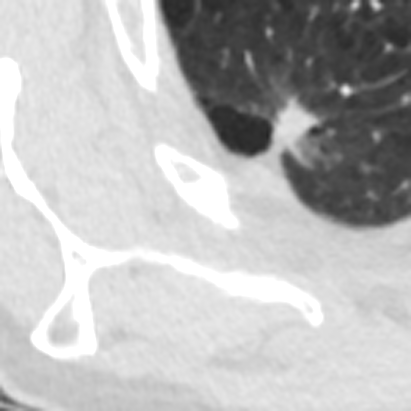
Thoracic CT, seven magnified axial slices from top to bottom, lung window.
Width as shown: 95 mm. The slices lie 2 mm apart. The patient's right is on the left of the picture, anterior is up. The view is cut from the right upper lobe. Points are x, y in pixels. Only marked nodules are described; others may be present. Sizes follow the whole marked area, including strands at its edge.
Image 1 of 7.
Solid lung nodule in the right upper lobe, about 10 by 7 mm. Position: (292, 122).
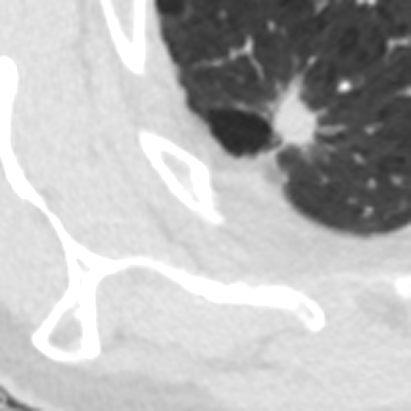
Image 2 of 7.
It measures about 12 by 9 mm on this slice.
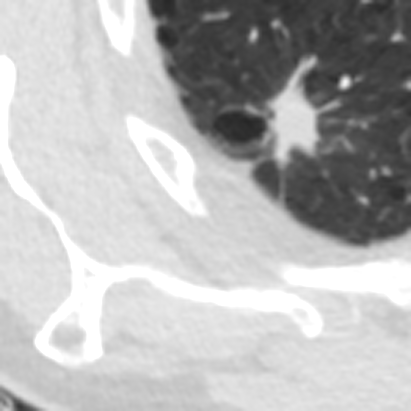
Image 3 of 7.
The lung nodule measures about 16 by 10 mm here. It is dense throughout, with no ground-glass part.
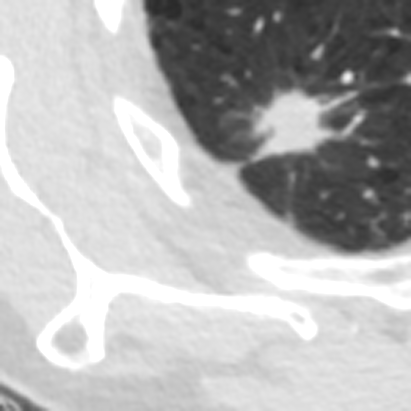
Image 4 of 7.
At this level it is about 16 by 13 mm.
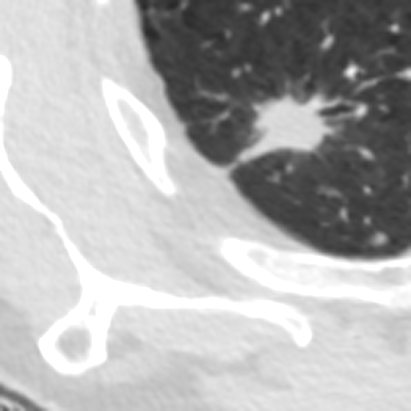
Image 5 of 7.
It measures about 20 by 13 mm on this slice.
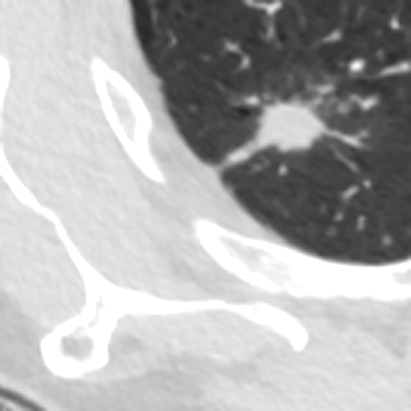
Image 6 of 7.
At this level it is about 14 by 10 mm.
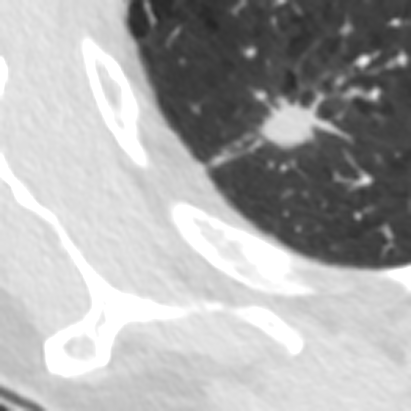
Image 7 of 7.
It measures about 12 by 8 mm on this slice.
IMPRESSION: Solid lung nodule in the right upper lobe, up to 20 mm on these images.